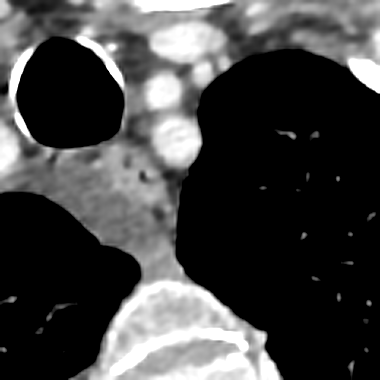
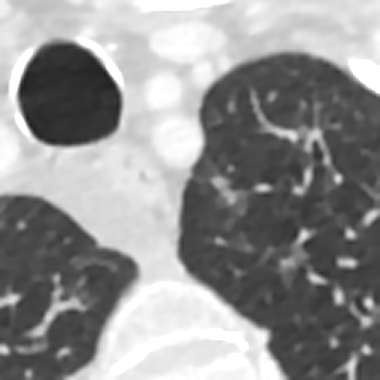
Chest CT, magnified axial slice, mediastinal window, then lung window.
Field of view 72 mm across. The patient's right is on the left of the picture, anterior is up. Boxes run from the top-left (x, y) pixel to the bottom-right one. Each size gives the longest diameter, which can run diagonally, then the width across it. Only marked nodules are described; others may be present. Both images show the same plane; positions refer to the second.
- Findings: Nodule in the lung, about 6 x 4 mm.
- Position: Its bounding box is (212, 177) to (243, 205).